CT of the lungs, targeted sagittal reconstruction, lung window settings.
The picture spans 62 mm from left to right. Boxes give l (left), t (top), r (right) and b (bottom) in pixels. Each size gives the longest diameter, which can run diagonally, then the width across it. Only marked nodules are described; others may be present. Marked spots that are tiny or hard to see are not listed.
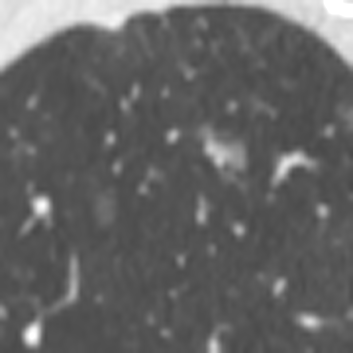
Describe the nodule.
There is a nodule in the lung, measuring about 6 mm.
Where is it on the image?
Position: l=225, t=142, r=250, b=170.